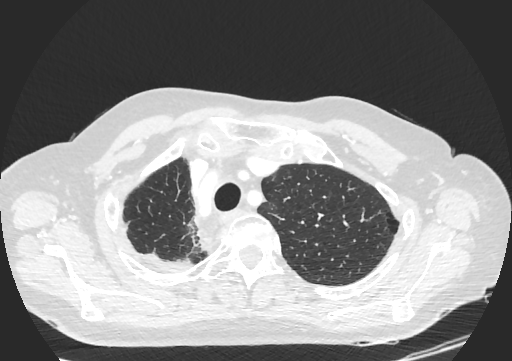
Thoracic CT with intravenous contrast, three axial slices from top to bottom, lung window (level -550, width 1400 HU).
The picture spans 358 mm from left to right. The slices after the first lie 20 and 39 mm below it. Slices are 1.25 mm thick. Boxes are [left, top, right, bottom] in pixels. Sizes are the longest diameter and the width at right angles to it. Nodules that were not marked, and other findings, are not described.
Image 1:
No nodule is marked on this slice.
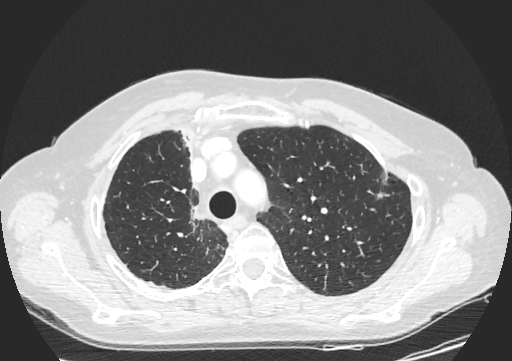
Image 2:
A lung nodule is seen in the left upper lobe; it measures about 0.6 x 0.5 cm on this slice. Position: [377, 192, 384, 198].
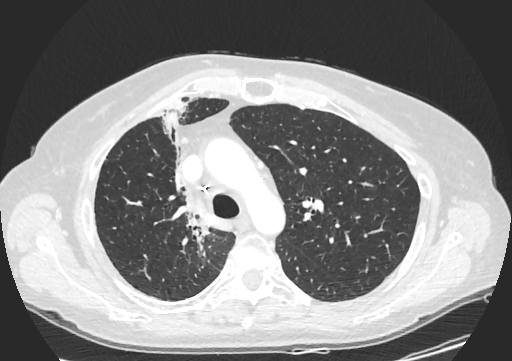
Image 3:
No nodule is marked on this slice.
Summary: Lung nodule in the left upper lobe, up to 0.6 cm on these images.